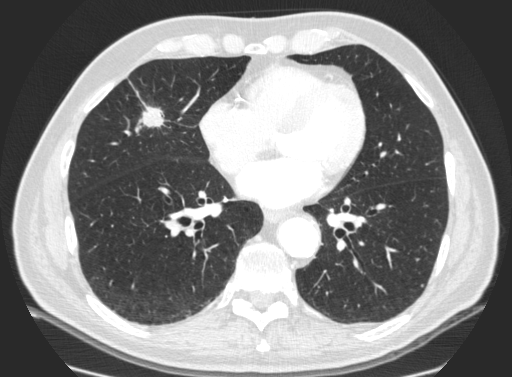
CT of the lungs, axial image, lung window (level -550, width 1400 HU).
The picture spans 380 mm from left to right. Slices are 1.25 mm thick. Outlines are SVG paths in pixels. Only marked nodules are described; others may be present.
{"findings": "Solid nodule in the right lung, anteriorly, surrounded by aerated lung, about 17 x 16 mm.", "position": "Its outline runs through M145 107L143 110L142 123L146 126H158L163 121L160 111L158 109H154L151 107Z."}